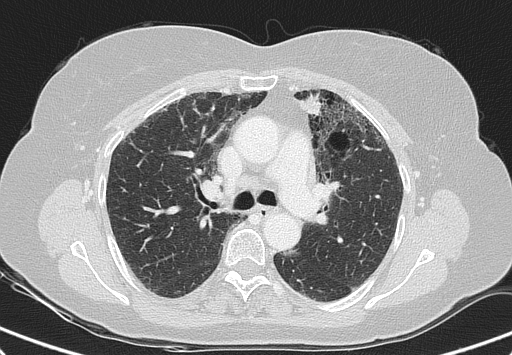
Chest CT with intravenous contrast, transverse slice, lung window (level -450, width 1500 HU).
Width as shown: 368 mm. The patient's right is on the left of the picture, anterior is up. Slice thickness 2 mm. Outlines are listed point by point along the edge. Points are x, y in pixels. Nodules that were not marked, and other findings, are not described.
This slice shows a solid pulmonary nodule of about 19 x 16 mm in the left lung, anteriorly. Outline: (319, 91) (316, 93) (310, 92) (305, 99) (300, 101) (300, 104) (303, 109) (313, 116) (316, 116) (321, 108) (321, 103) (319, 100) (321, 92).